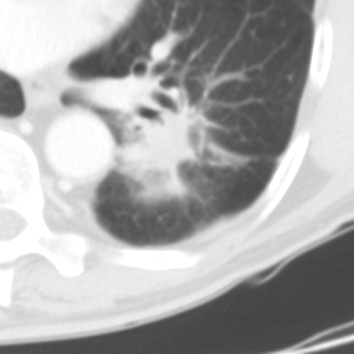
CT of the chest, series of six magnified axial images, cranial to caudal, lung window.
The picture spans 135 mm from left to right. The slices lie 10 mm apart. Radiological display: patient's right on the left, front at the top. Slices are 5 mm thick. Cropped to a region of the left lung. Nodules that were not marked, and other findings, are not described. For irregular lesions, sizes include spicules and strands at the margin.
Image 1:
A solid mass is seen in the left lung; it measures about 3.5 x 2.3 cm on this slice. It is dense throughout, with no ground-glass part.
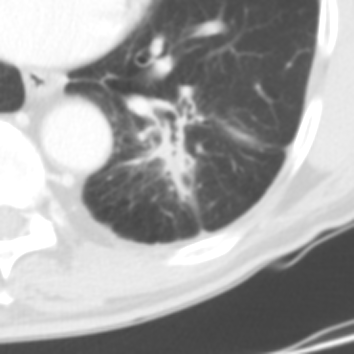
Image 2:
It measures about 2.7 x 1.3 cm on this slice.
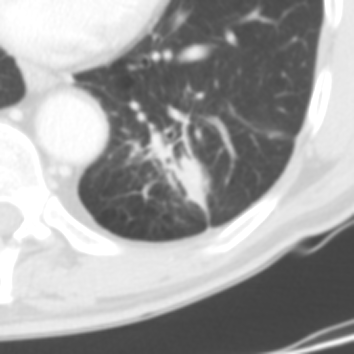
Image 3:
About 2.0 x 1.0 cm here.
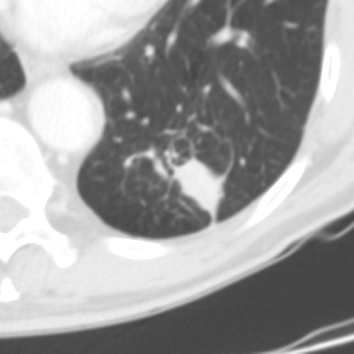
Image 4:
About 2.2 x 1.3 cm here.
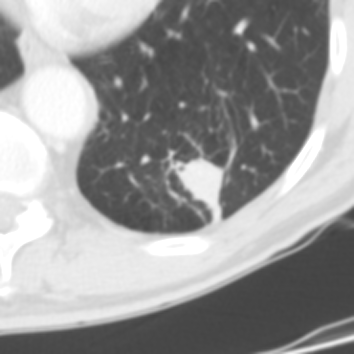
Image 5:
About 2.6 x 1.5 cm here.
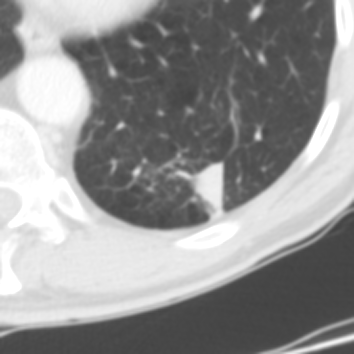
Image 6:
It measures about 2.0 x 1.0 cm on this slice.
IMPRESSION: Solid mass in the left lung, up to 3.5 cm on these images.